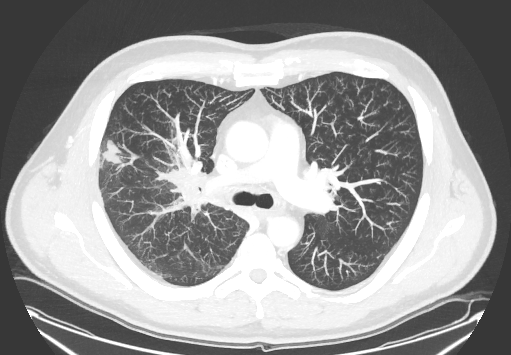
Thoracic CT with intravenous contrast, axial maximum intensity projection, 10 mm slab, lung window settings.
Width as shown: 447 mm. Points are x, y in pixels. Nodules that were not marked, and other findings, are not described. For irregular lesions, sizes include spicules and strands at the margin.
Findings: This projection shows two pulmonary lesions. (1) Solid nodule, 1.9 x 1.5 cm, in the right lung, at (110, 156). (2) Solid mass, 5.4 x 4.2 cm, in the right lung, at (193, 184).
IMPRESSION: Multiple pulmonary lesions in the right lung, up to 5.4 cm here.